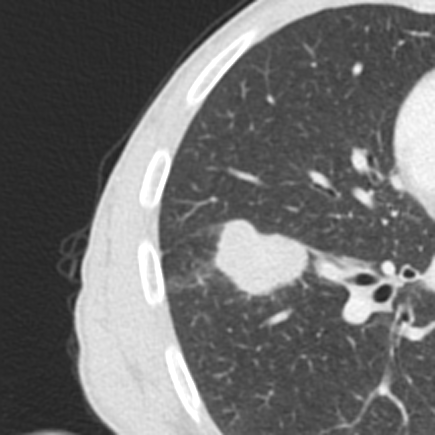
CT of the lungs, magnified axial image, lung window (level -500, width 1500 HU).
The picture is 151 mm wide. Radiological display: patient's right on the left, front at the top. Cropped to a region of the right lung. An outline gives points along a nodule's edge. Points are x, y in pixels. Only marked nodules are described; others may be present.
- Findings: This slice shows a solid lung mass of about 33 x 28 mm in the right lung, away from the chest wall.
- Appearance: It is dense throughout, with no ground-glass part.
- Position: Its edge follows 225,226 218,247 217,267 244,292 252,296 264,298 292,286 310,262 307,249 285,236 262,234 245,220 236,220.